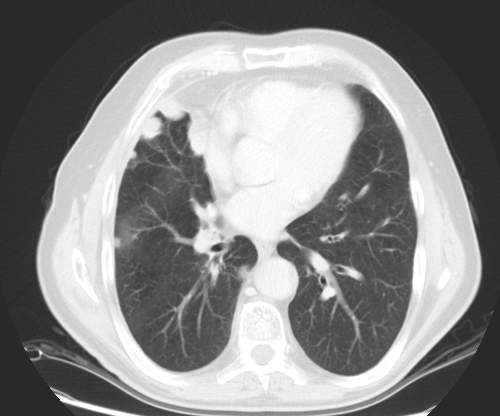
Thoracic CT with intravenous contrast, seven axial slices from top to bottom, lung window settings.
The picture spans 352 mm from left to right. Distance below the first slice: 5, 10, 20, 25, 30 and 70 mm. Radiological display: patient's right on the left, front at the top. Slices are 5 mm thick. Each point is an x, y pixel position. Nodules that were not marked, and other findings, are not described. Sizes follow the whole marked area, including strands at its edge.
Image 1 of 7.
There are four pulmonary lesions on this slice. (1) 19 x 13 mm lesion in the right lung, anteriorly, at (153, 128). (2) 20 x 12 mm lesion in the right lung, anterior, at (172, 112). (3) 31 x 20 mm lesion in the right lung, anteriorly, at (199, 133). (4) Solid lesion, 11 x 7 mm, in the basal zone of the right lung, at (244, 270).
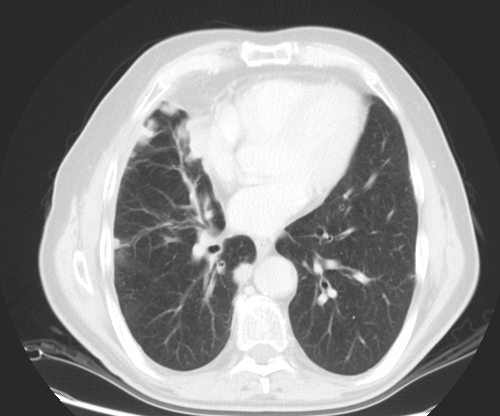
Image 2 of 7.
This slice shows two pulmonary nodules. (1) Lesion, 25 x 16 mm, in the right lung, anterior, at (147, 132). (2) 20 x 12 mm solid lesion in the basal zone of the right lung, at (240, 273).
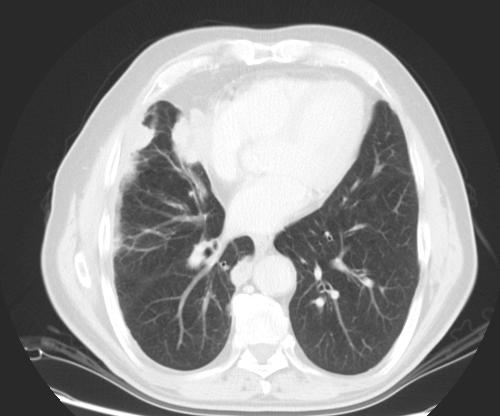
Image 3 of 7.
This slice shows at least three lesions. (1) Elongated, band-like lesion, 96 x 16 mm, in the right lung, anteriorly, at (145, 134). (2) Lesion, 35 x 15 mm, in the right lung, anteriorly, at (184, 146). (3) 25 x 13 mm solid lesion in the right basal lung, at (242, 272).
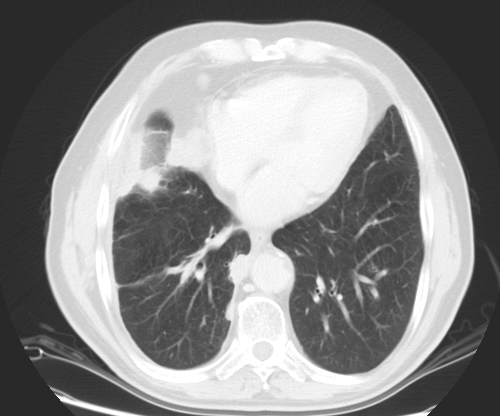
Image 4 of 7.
At least two lesions are seen on this slice. (1) 73 x 48 mm irregular mass or group of merging nodules in the right lung, anteriorly, at (186, 153). (2) Elongated, band-like lesion, 48 x 14 mm, in the basal zone of the right lung, at (239, 266).
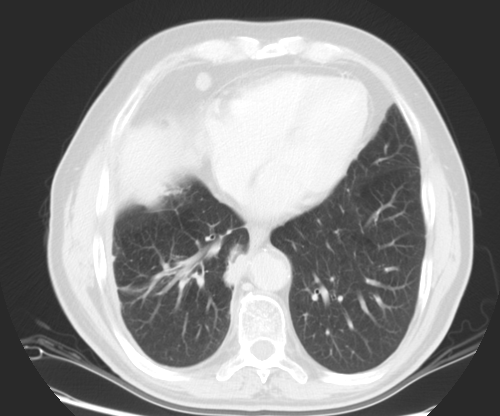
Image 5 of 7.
Solid lesion in the right basal lung, about 26 x 11 mm. Location on the image: (235, 268).
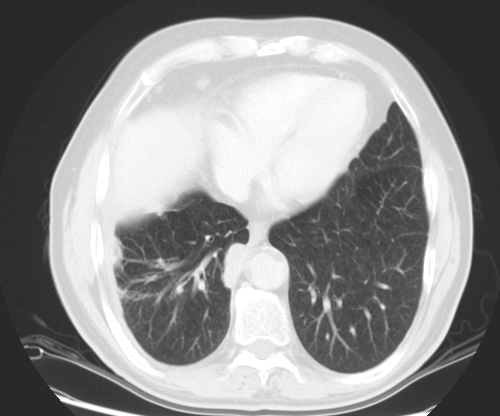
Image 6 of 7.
This slice shows two pulmonary lesions. (1) Elongated opacity, 24 x 8 mm, in the right basal lung, at (117, 249). (2) 36 x 14 mm solid lesion in the right basal lung, at (235, 259).
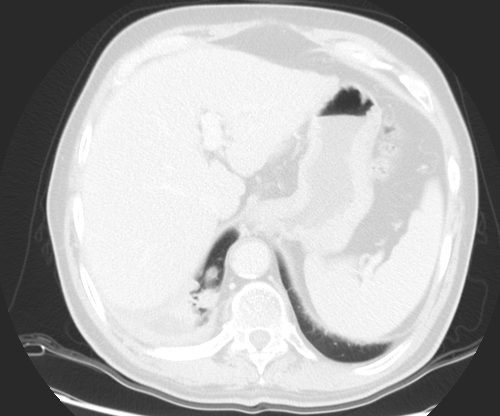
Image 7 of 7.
There is an irregular mass or group of merging nodules in the right basal zone, measuring about 70 x 32 mm. Location on the image: (201, 295).
Conclusion: These slices show multiple lesions in the right lung.